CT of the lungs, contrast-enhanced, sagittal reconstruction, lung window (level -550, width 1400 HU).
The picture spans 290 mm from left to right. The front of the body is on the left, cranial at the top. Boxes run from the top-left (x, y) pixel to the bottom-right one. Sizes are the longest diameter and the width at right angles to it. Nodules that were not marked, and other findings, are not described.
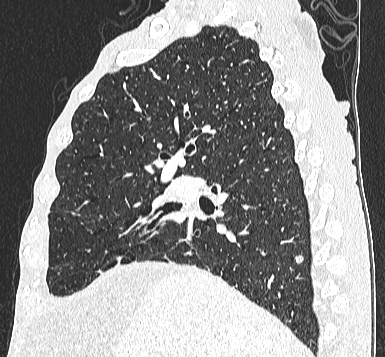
Findings: There is a solid nodule in the lower lung, posterior, measuring about 6 mm. It is dense throughout, with no ground-glass part. It lies within (297, 256) to (303, 263).
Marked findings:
Lower lung: solid nodule, mean diameter 6 mm.